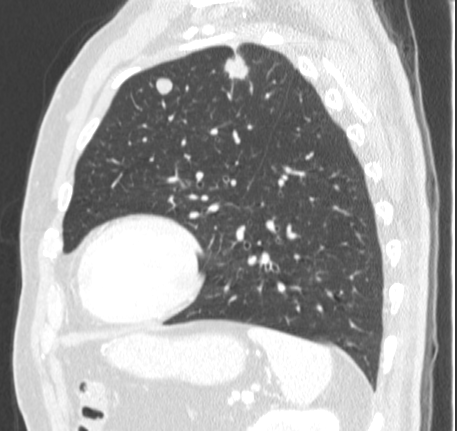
Thoracic CT with intravenous contrast, sagittal reformatted image, lung window settings.
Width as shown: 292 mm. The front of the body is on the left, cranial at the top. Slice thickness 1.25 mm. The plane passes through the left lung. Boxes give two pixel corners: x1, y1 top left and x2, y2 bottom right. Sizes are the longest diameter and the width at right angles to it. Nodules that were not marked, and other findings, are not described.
Findings: There are two pulmonary nodules on this plane. (1) Solid lung nodule, 13 x 11 mm, in the left upper lung, anterior, within x1=156 y1=78 x2=172 y2=95. (2) 16 x 15 mm solid mass in the left apical lung, within x1=224 y1=55 x2=248 y2=77.
Summary: Multiple pulmonary nodules, up to 16 mm here.